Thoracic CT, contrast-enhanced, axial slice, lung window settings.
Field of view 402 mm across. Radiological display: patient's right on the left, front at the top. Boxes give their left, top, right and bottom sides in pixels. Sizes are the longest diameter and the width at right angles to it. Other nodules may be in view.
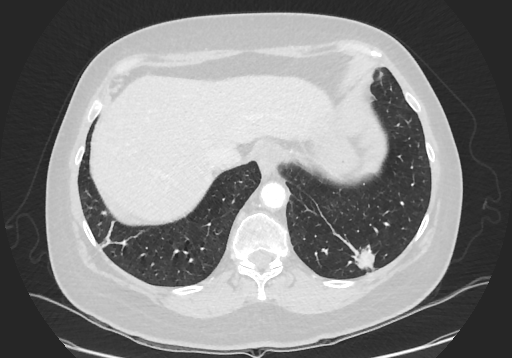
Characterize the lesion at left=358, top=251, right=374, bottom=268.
Solid lung nodule in the left lower lobe, posteriorly, about 1.5 x 1.5 cm.